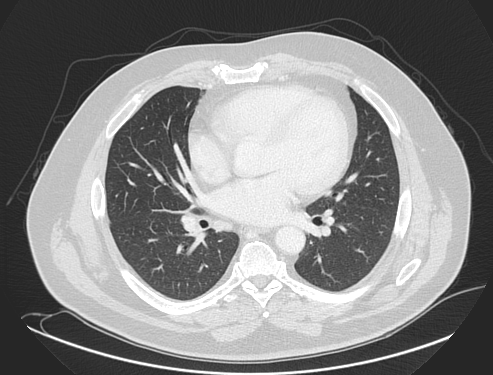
Chest CT with intravenous contrast, five axial slices from top to bottom, lung window.
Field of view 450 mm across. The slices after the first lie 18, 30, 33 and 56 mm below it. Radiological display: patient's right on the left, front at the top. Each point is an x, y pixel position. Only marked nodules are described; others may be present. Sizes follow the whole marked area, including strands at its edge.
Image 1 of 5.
No nodule is recorded at this level.
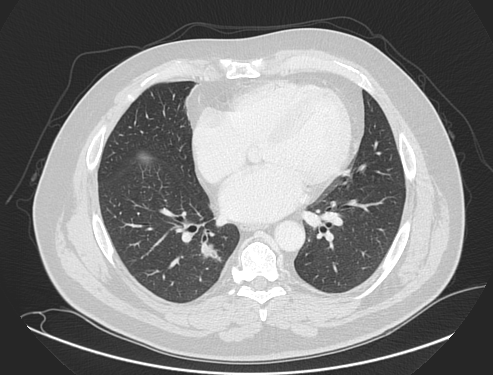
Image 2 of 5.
There is a solid nodule in the right lung, posterior, measuring about 2.2 x 1.2 cm. This slice passes near its upper edge. It lies at (208, 251).
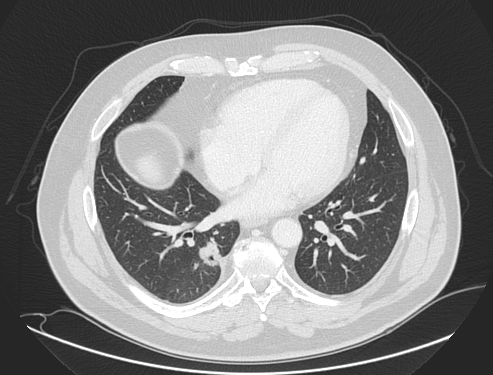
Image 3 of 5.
At this level it is about 2.3 x 2.0 cm. It lies at (210, 254).
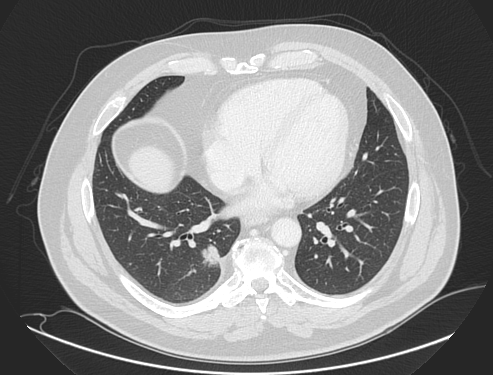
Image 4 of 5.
The nodule measures about 2.2 x 1.7 cm here. Location on the image: (212, 259).
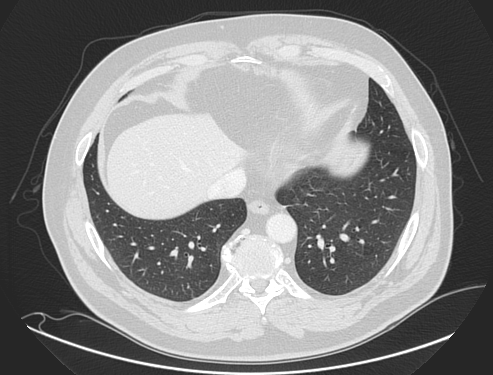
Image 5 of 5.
No nodule is recorded at this level.
Conclusion: Solid nodule in the right lung, up to 2.3 cm on these images.